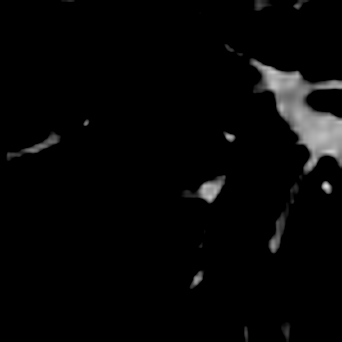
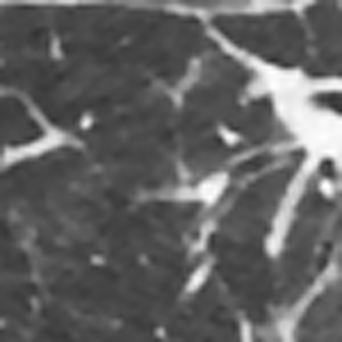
Chest CT, magnified transverse slice, mediastinal window, then lung window.
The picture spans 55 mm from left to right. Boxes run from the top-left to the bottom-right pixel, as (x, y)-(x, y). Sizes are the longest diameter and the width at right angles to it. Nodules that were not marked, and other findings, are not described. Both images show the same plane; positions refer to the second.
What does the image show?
Solid nodule in the lung, away from the chest wall, about 6 x 4 mm.
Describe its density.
It is dense throughout, with no ground-glass part.
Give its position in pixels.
Position: (196, 174)-(231, 209).